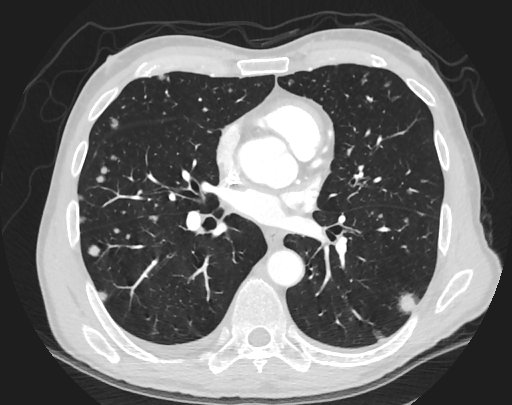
Thoracic CT, axial image, lung window.
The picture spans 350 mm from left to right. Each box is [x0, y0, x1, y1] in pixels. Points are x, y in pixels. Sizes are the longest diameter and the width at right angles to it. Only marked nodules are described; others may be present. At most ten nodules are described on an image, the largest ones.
{"findings": "This slice shows many nodules. (1) 0.5 x 0.4 cm nodule in the right mid lung, in contact with the chest wall pleura, at (81, 197). (2) Nodule, 0.5 x 0.4 cm, in the right mid zone, at (83, 220). (3) Nodule, 0.8 x 0.8 cm, in the right mid zone, peripheral, within [88, 245, 99, 256]. (4) 0.8 x 0.6 cm irregular nodule or cluster of touching nodules in the mid zone of the right lung, within [95, 166, 108, 183]. (5) 0.9 x 0.6 cm nodule in the right mid lung, posteriorly, in contact with the chest wall pleura, within [98, 291, 107, 302]. (6) Nodule, 0.5 x 0.4 cm, in the right lung, away from the chest wall, within [111, 155, 118, 159]. (7) 0.7 x 0.6 cm nodule in the right lung, anterior, peripheral, within [111, 118, 118, 127]. (8) Nodule, 0.6 x 0.5 cm, in the mid zone of the right lung, within [150, 216, 158, 222]. (9) Nodule, 0.5 x 0.4 cm, in the mid zone of the right lung, anterior, against the costal pleura, within [158, 75, 164, 80]. (10) Nodule, 1.5 x 1.4 cm, in the left lung, posteriorly, abutting the pleura, within [399, 293, 418, 314].", "impression": "Multiple pulmonary nodules in both lungs, up to 1.5 cm here."}